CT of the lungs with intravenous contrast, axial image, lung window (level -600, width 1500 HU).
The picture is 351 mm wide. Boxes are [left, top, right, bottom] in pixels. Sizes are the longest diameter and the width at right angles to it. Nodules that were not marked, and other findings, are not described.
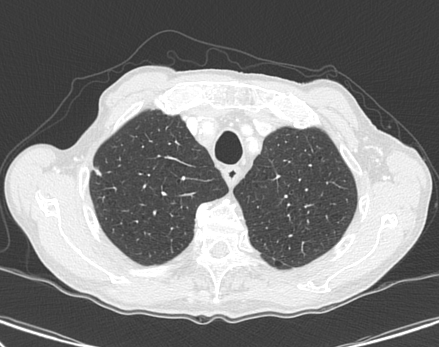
Findings: Nodule in the right upper zone, abutting the pleura, about 9 x 5 mm. Its bounding box is [93, 167, 101, 176].
Impression: Nodule in the right upper zone, mean diameter 7 mm.